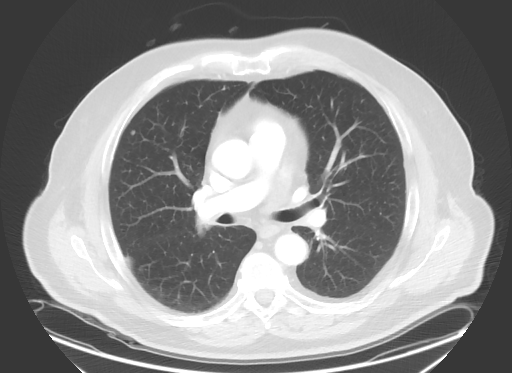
CT of the lungs with intravenous contrast, series of five axial images, cranial to caudal, lung window.
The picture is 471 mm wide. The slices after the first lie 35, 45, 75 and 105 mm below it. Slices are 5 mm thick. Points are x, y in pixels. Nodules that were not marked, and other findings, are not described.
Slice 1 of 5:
This slice shows a lung nodule of about 6 by 4 mm in the right mid lung, anteriorly, subpleural. It lies at (133, 133).
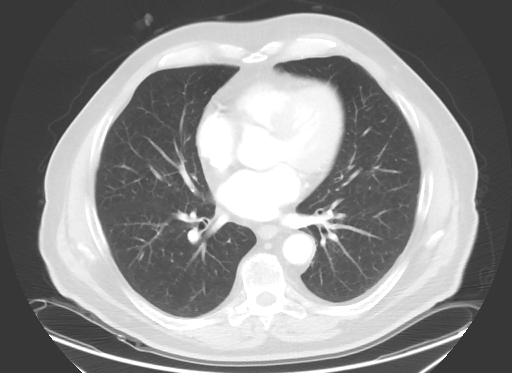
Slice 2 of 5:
No marked nodule on this slice.
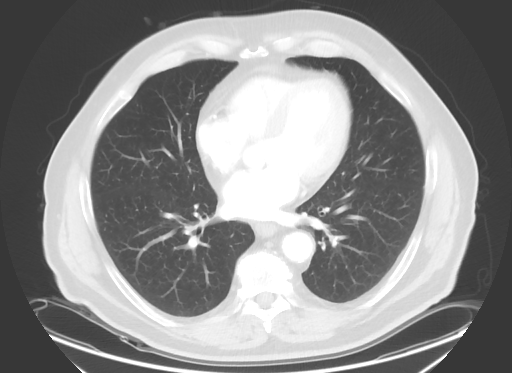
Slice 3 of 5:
No nodule is marked on this slice.
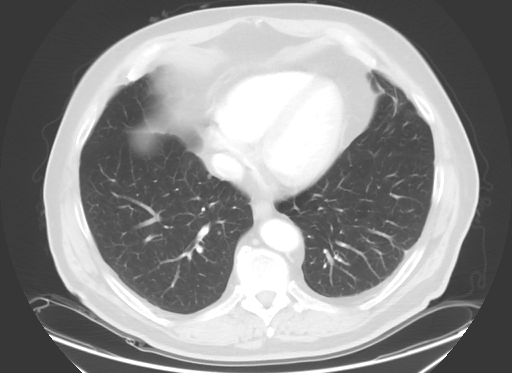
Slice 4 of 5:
This slice shows a lung nodule of about 4 mm in the right lower lobe, surrounded by aerated lung. Location on the image: (219, 233).
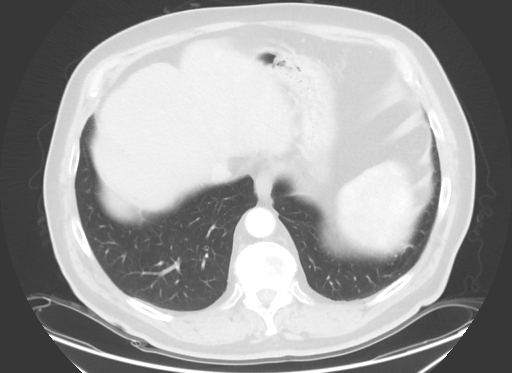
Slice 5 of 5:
No nodule is marked on this slice.
Conclusion: These slices show two nodules in the right lung.